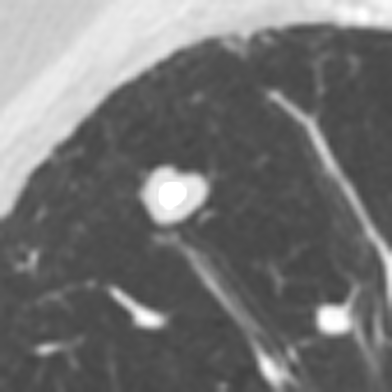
Chest CT, enlarged axial image, lung window (level -600, width 1600 HU).
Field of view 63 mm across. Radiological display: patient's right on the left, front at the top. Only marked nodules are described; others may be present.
Rounded nodule in the lung, about 1.2 x 1.0 cm.